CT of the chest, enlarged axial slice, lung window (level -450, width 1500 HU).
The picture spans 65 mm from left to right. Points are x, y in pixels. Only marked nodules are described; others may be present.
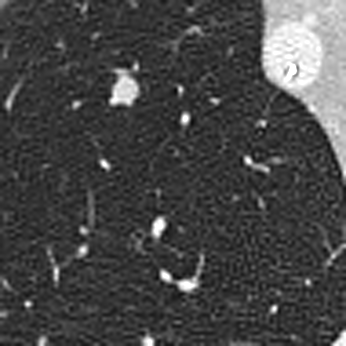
- Findings: A solid nodule is seen in the lung; it measures about 6 by 4 mm on this slice.
- Position: (127, 90).